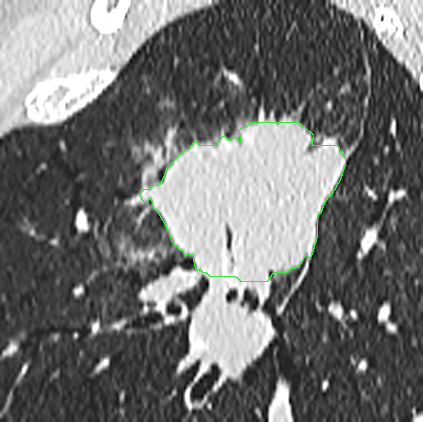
CT of the lungs, sagittal reconstruction, magnified, lung window.
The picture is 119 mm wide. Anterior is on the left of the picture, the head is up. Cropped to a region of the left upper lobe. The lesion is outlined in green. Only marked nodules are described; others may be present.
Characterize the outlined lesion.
This plane shows a solid mass of about 5.8 x 4.4 cm in the left upper lobe.